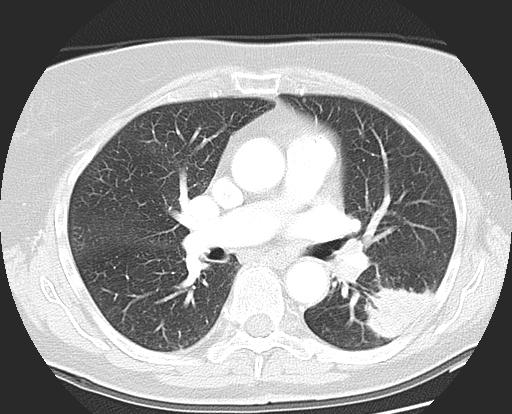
CT of the chest with intravenous contrast, whole-chest slice followed by magnified views.
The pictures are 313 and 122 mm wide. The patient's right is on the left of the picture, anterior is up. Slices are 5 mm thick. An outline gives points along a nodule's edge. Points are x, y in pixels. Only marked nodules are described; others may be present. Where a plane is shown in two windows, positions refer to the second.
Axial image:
There is a solid mass in the left mid zone, posterior, in contact with the chest wall pleura, measuring about 44 x 29 mm. Its edge follows 430,291 412,293 387,289 374,297 374,306 364,301 364,309 368,315 367,325 383,337 398,336 425,309 432,297.
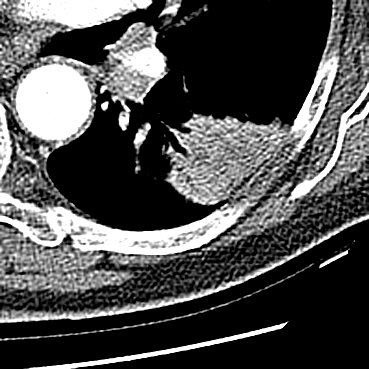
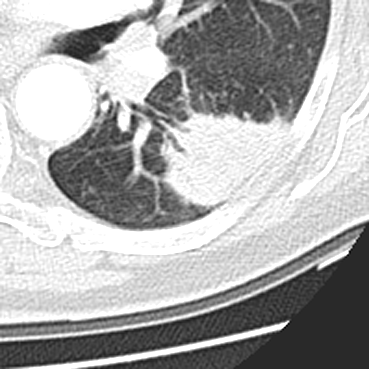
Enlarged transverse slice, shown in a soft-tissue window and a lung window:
At this level it is about 44 x 29 mm. On the soft-tissue window it remains visible, about 60 HU. Outline: 284,120 249,122 203,115 197,121 185,124 178,131 178,146 165,137 159,140 159,151 167,164 165,182 196,205 223,203 273,153 286,131.
Summary: Solid mass in the left mid zone, up to 44 mm on these images.